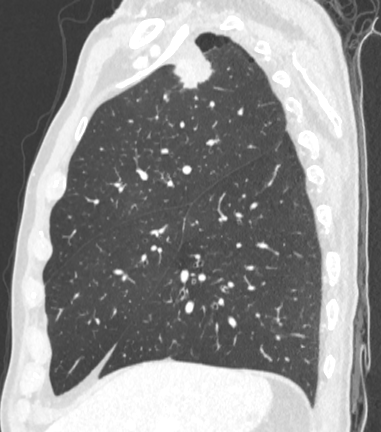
Thoracic CT with intravenous contrast, sagittal reformatted image, lung window.
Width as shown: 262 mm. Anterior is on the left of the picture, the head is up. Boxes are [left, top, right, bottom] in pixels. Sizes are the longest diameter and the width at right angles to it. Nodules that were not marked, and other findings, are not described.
Findings: There is a solid mass in the apical lung, measuring about 31 by 25 mm. It is of uniform soft-tissue density and hides the vessels within it. Position: [175, 44, 210, 88].
IMPRESSION: Solid mass in the apical lung, 31 mm.